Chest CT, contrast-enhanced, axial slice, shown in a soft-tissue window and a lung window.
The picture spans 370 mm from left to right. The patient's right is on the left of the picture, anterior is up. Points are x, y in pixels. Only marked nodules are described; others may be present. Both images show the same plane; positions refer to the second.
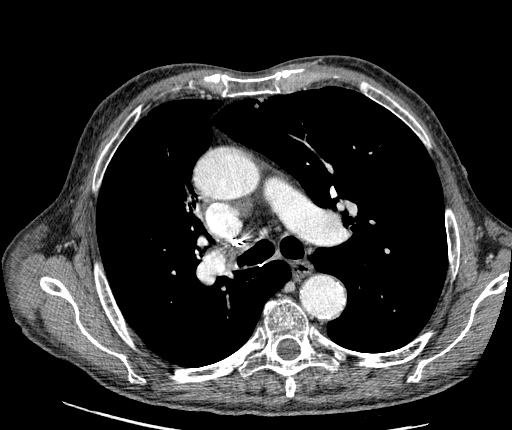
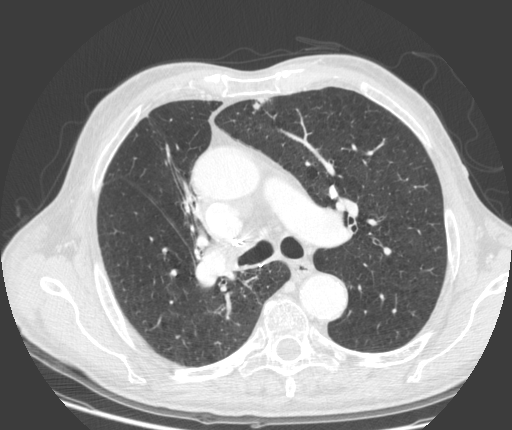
- Findings: This slice shows a solid nodule of about 8 by 5 mm in the lung, anteriorly.
- Position: (257, 107).
- Impression: 8 mm solid nodule in the lung.